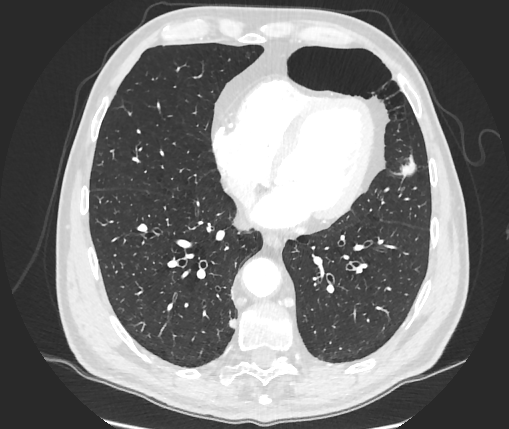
CT of the lungs, axial image, lung window (level -550, width 1400 HU).
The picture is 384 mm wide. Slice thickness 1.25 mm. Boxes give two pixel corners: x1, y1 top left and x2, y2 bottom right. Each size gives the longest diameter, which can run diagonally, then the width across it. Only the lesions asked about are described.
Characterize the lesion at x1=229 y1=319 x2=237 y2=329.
Solid nodule in the right lower lobe, posterior, about 8 mm.